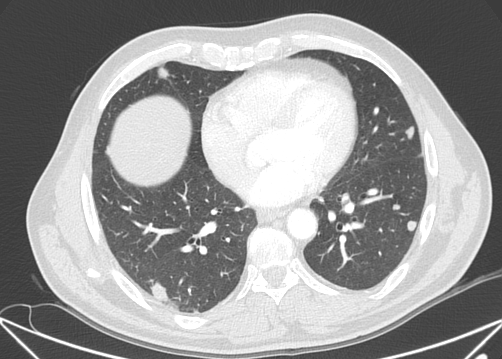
CT of the lungs, contrast-enhanced, series of six axial images, cranial to caudal, lung window settings.
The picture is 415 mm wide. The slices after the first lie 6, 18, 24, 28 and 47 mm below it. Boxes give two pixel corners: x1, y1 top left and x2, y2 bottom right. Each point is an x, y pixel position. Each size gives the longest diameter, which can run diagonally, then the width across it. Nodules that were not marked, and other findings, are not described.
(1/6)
There are six pulmonary nodules on this slice. (1) 3 mm nodule in the right lower zone, at (112, 201). (2) Solid nodule, 20 by 13 mm, in the right lower lobe, posteriorly, in contact with the chest wall pleura, within x1=150 y1=283 x2=169 y2=302. (3) 11 by 10 mm solid nodule in the right lower lung, anteriorly, within x1=158 y1=67 x2=169 y2=79. (4) Nodule, 6 by 4 mm, in the lower zone of the left lung, within x1=393 y1=206 x2=399 y2=209. (5) 10 by 7 mm nodule in the left lower zone, within x1=406 y1=127 x2=414 y2=138. (6) Nodule, 10 by 8 mm, in the lower zone of the left lung, posteriorly, abutting the pleura, within x1=408 y1=221 x2=417 y2=231.
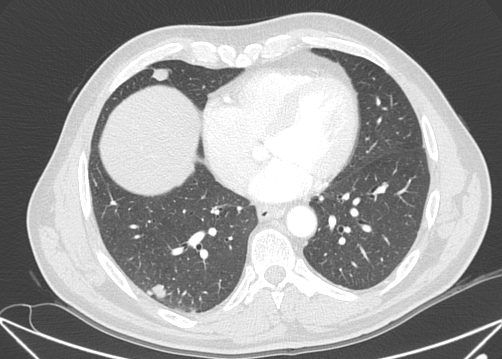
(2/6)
There are two pulmonary nodules on this slice. (1) Solid nodule, 16 by 13 mm, in the right lower lobe, posterior, against the costal pleura, within x1=147 y1=284 x2=166 y2=299. (2) 14 by 11 mm solid nodule in the right lower lung, anteriorly, within x1=153 y1=69 x2=168 y2=81.
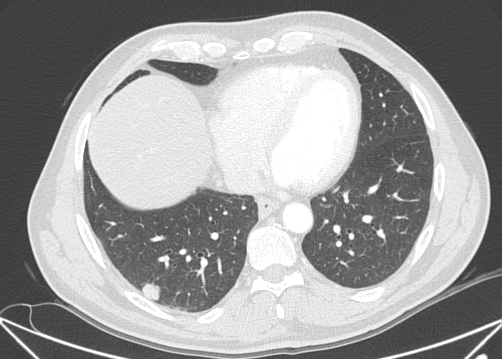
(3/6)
Solid nodule in the right lower lobe, posteriorly, abutting the pleura, about 16 by 14 mm. It is of uniform soft-tissue density and hides the vessels within it. Its bounding box is x1=143 y1=284 x2=159 y2=300.
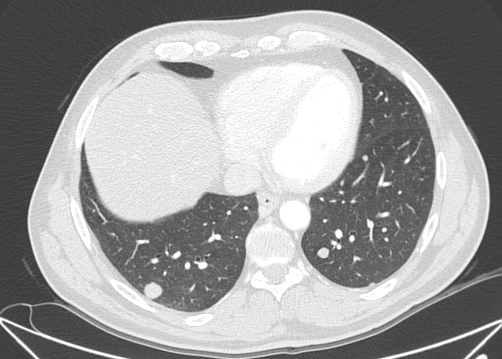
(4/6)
This slice shows three pulmonary nodules. (1) Solid nodule, 17 by 14 mm, in the right lower lobe, posteriorly, abutting the pleura, within x1=144 y1=283 x2=163 y2=299. (2) 11 by 9 mm nodule in the left lower zone, posteriorly, surrounded by aerated lung, within x1=317 y1=247 x2=328 y2=257. (3) Nodule, 6 mm, in the left lower lung, within x1=362 y1=155 x2=368 y2=161.
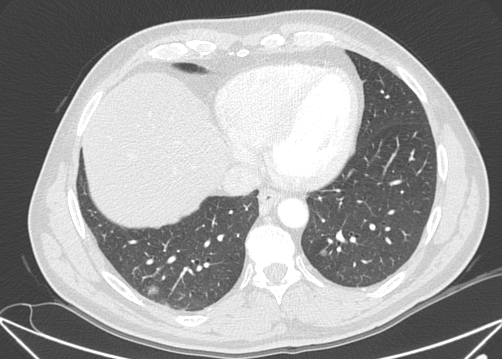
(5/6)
Two nodules are seen on this slice. (1) Solid nodule, 10 by 8 mm, in the right lower lobe, posteriorly, within x1=148 y1=285 x2=158 y2=296. (2) 6 mm nodule in the left lower lung, posteriorly, within x1=320 y1=249 x2=327 y2=256.
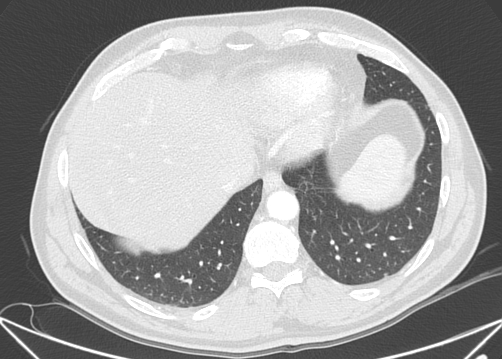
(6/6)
This slice shows a nodule of about 4 mm in the left lower zone, posteriorly, abutting the pleura. It lies at (386, 275).
Conclusion: These slices show multiple nodules in both lungs.